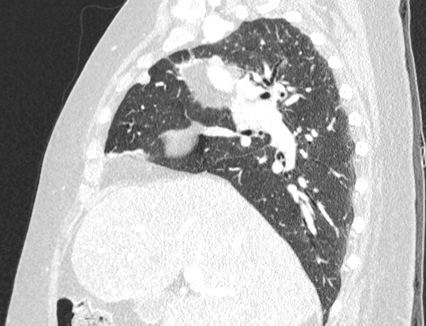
Thoracic CT, contrast-enhanced, sagittal reformatted image, lung window.
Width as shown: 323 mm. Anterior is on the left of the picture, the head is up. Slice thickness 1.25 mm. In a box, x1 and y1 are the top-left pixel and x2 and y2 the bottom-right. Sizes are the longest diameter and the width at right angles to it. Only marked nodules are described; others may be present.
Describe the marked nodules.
This plane shows two pulmonary nodules. (1) 10 x 7 mm solid nodule, anterior, within x1=140 y1=74 x2=150 y2=83. (2) Solid nodule, 10 x 7 mm, within x1=213 y1=54 x2=222 y2=62.